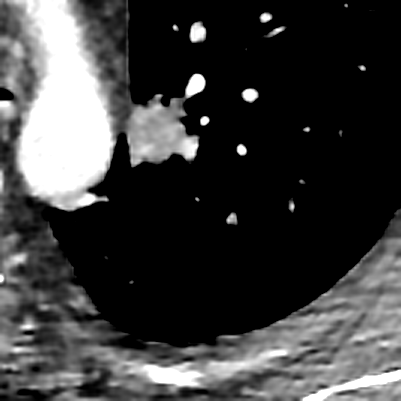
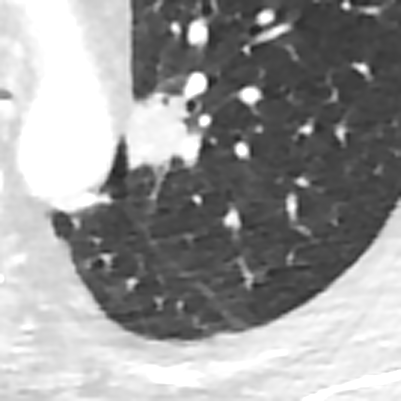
CT of the lungs, enlarged transverse slice, shown in a soft-tissue window and a lung window.
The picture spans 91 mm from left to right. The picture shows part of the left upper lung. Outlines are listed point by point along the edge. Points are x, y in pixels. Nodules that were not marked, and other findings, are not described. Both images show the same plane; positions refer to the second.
On this image: This slice shows a solid pulmonary nodule of about 19 by 19 mm in the upper zone of the left lung, abutting the mediastinal or hilar structures. It is of uniform soft-tissue density and hides the vessels within it. On the soft-tissue window it remains visible, about 80 HU. Its outline runs through (130, 106) (127, 143) (134, 167) (160, 165) (173, 156) (189, 165) (201, 151) (198, 140) (183, 133) (189, 107) (182, 100) (167, 107) (157, 99).
IMPRESSION: Solid pulmonary nodule in the left upper zone, 19 mm.